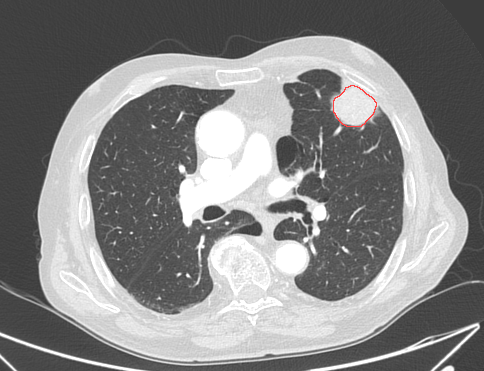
Chest CT, transverse slice, lung window settings.
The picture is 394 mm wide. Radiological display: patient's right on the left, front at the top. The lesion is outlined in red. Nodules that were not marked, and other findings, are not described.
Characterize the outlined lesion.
A solid mass is seen in the mid zone of the left lung, anterior; it measures about 3.4 x 3.3 cm on this slice.